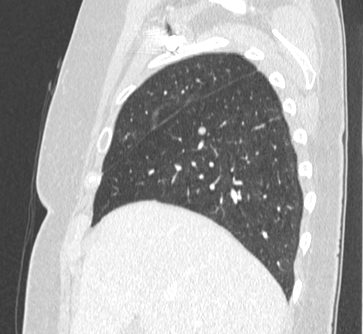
Thoracic CT, contrast-enhanced, sagittal reformat, lung window (level -600, width 1600 HU).
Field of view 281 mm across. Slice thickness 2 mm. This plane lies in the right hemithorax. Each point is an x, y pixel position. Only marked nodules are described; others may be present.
{"findings": "There is a pulmonary nodule in the right mid lung, measuring about 5 mm.", "position": "(202, 130).", "impression": "Right mid zone: pulmonary nodule, 5 mm."}